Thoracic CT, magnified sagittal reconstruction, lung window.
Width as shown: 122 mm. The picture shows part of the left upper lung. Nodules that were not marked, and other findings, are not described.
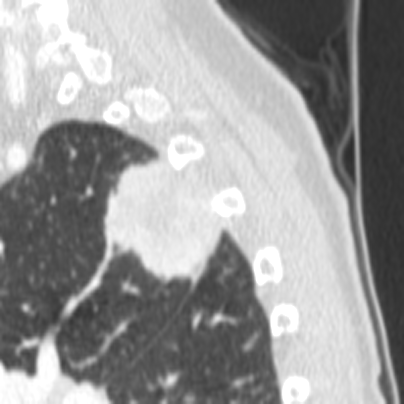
FINDINGS: Solid lung mass in the upper zone of the left lung, about 41 by 32 mm. It is of uniform soft-tissue density and hides the vessels within it.
Summary: 41 mm solid lung mass in the left upper zone. A lung mass over 3 cm is treated as cancer until proven otherwise and usually needs PET/CT and tissue sampling.